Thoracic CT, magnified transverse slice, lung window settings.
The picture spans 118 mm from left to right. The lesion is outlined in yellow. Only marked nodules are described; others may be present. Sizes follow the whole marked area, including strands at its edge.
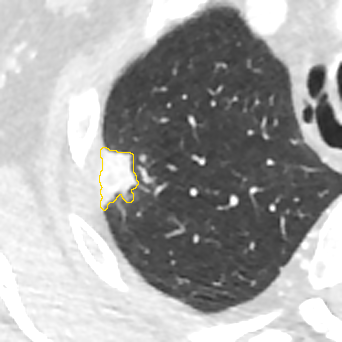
Findings: This slice shows a solid nodule of about 2.1 x 1.6 cm in the lung.